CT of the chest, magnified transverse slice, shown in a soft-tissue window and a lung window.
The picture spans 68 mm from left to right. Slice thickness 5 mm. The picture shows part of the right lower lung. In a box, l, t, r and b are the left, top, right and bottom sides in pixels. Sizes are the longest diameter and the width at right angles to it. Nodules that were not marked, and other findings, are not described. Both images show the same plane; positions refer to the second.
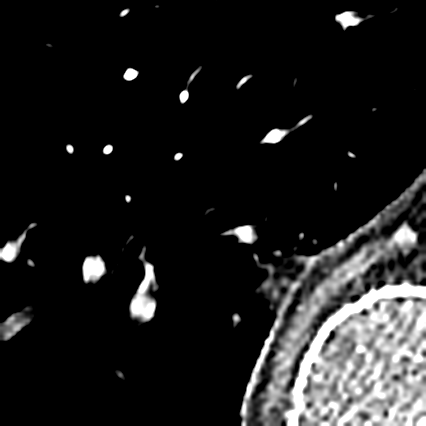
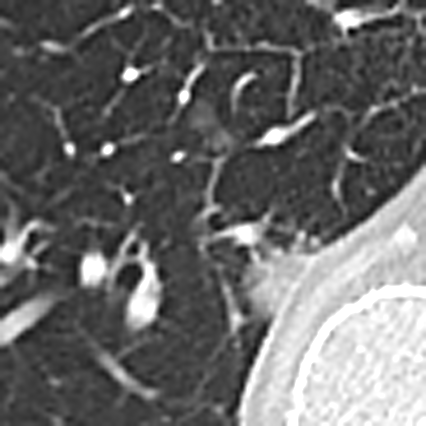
Description: Nodule in the right lower zone, about 19 x 11 mm. Its bounding box is l=236, t=232, r=332, b=328.
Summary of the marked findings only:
19 mm nodule in the lower zone of the right lung.